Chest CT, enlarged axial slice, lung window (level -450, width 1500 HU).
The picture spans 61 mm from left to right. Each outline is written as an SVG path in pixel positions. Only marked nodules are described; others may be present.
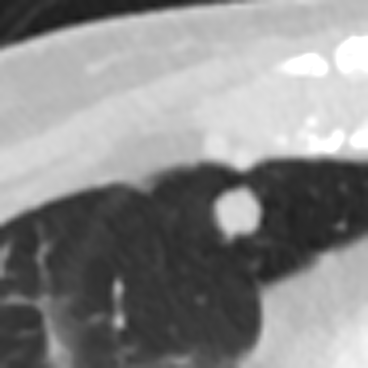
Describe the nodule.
A solid nodule is seen in the lung; it measures about 7 mm on this slice.
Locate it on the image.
Outline: M226 199L222 224L232 232L255 231L261 217L257 205L247 195Z.